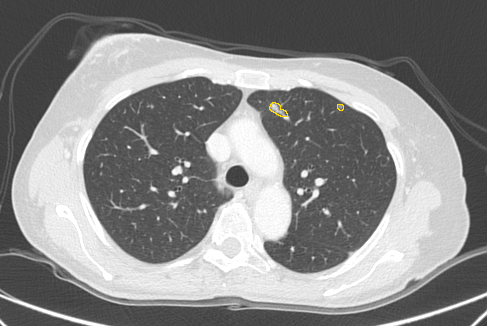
CT of the chest with intravenous contrast, axial image at the level of the upper lung zones, lung window settings.
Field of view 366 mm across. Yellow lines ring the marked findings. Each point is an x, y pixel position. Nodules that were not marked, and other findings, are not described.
FINDINGS: Two nodules are seen on this slice. (1) 14 x 6 mm nodule in the left upper lung, anterior, at (274, 107). (2) 4 mm nodule in the left upper lung, anteriorly, at (340, 107).
Summary: Two pulmonary nodules in the left lung, the largest 14 mm on this slice.